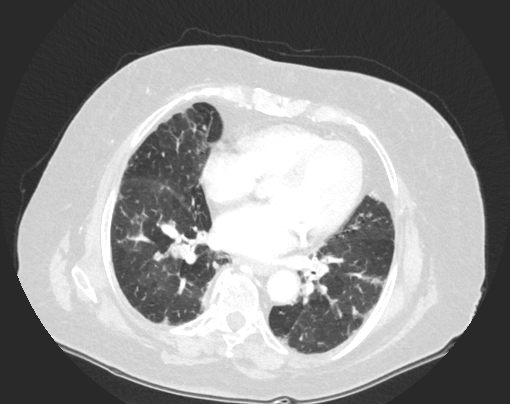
Chest CT with intravenous contrast, whole-chest slice followed by magnified views.
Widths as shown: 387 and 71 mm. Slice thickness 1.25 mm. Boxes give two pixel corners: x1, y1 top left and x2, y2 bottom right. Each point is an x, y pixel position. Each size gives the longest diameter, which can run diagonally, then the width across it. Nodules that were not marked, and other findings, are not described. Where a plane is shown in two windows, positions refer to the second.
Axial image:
There is a nodule in the right lung, anteriorly, measuring about 5 by 3 mm. Position: (205, 128).
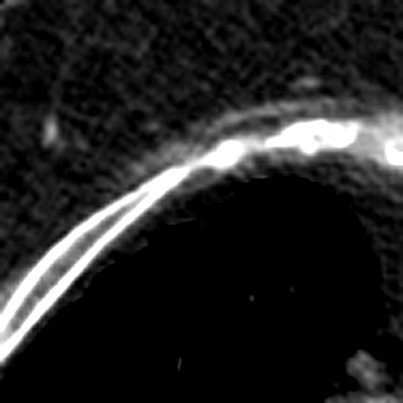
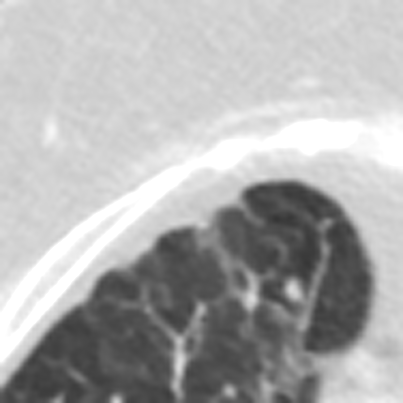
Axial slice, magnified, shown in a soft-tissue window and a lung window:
There is a nodule in the lung, measuring about 5 by 3 mm. Position: x1=287 y1=279 x2=308 y2=306.
Conclusion: Nodule in the right lung. It has a volume of about 37 mm³ and a craniocaudal extent of 4 mm.